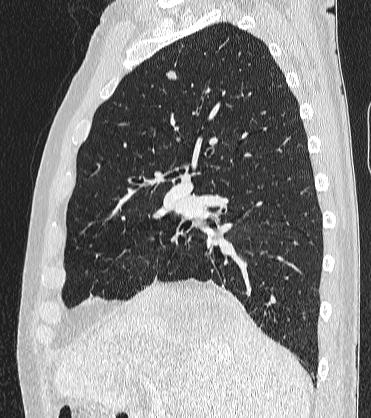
CT of the lungs, sagittal reformat, lung window.
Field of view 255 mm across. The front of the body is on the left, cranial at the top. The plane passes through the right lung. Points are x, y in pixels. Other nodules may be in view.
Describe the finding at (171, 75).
Solid nodule in the right upper lung, anterior, about 7 mm.